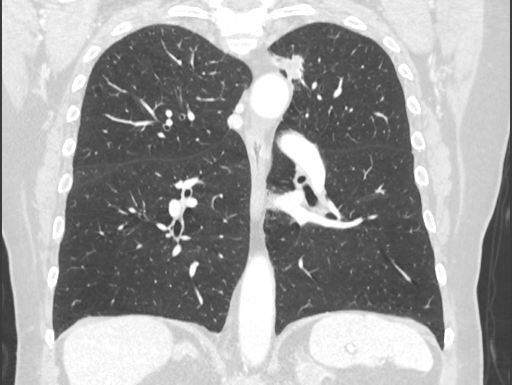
CT of the chest, coronal reconstruction, lung window (level -600, width 1600 HU).
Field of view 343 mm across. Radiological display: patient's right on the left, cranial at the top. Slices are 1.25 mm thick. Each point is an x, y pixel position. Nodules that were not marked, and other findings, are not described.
- Findings: There is a solid nodule in the left upper lobe, measuring about 19 by 15 mm.
- Appearance: It is of uniform soft-tissue density and hides the vessels within it.
- Position: (294, 66).